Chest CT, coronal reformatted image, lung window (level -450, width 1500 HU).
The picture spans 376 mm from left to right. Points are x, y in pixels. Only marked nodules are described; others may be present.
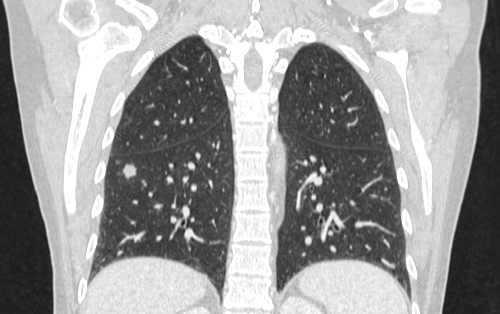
Solid lung nodule in the mid zone of the right lung, about 12 by 10 mm. It lies at (130, 171).